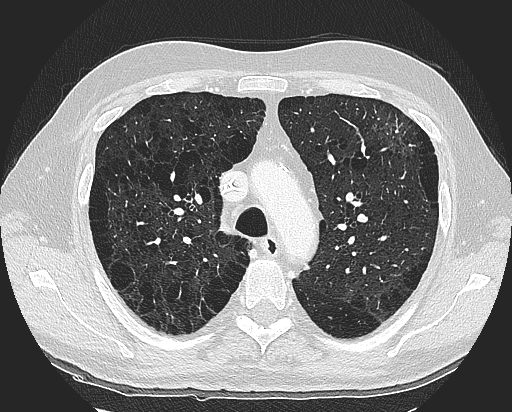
CT of the lungs, contrast-enhanced, series of four axial images, cranial to caudal, lung window.
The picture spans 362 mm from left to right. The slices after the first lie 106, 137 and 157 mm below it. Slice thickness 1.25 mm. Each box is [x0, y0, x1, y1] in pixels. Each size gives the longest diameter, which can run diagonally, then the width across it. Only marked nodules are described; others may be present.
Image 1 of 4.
No nodule is marked on this slice.
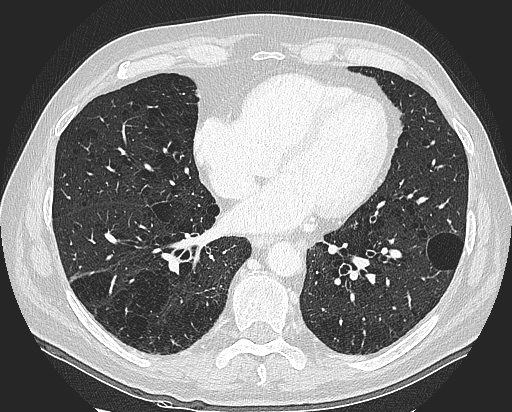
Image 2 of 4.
No marked nodule on this slice.
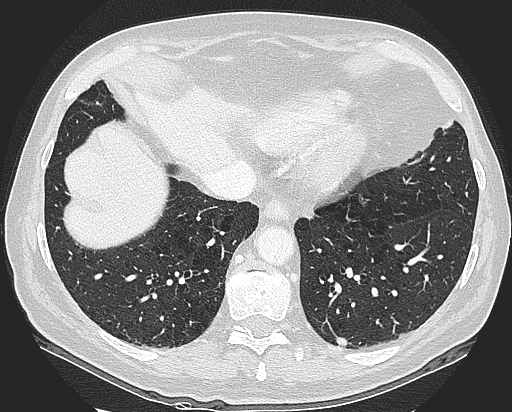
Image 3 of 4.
A solid nodule is seen in the left lower lobe, posterior, against the costal pleura; it measures about 0.8 x 0.6 cm on this slice. It is dense throughout, with no ground-glass part. Its bounding box is [338, 337, 347, 346].
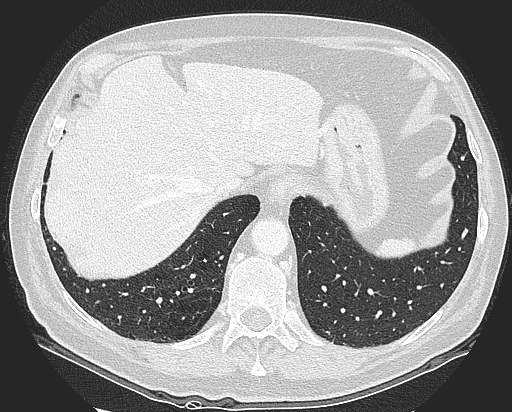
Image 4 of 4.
No marked nodule on this slice.
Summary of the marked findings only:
Solid nodule in the left lower lobe, up to 0.8 cm on these images.